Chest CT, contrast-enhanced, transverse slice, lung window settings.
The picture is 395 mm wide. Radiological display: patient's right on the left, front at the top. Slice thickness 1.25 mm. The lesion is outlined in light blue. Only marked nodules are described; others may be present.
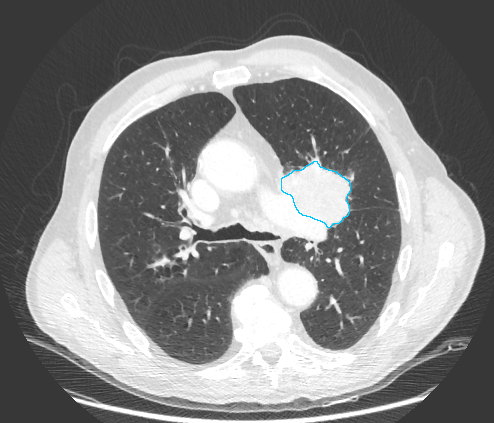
FINDINGS: A solid lung mass is seen in the left upper zone; it measures about 59 by 42 mm on this slice.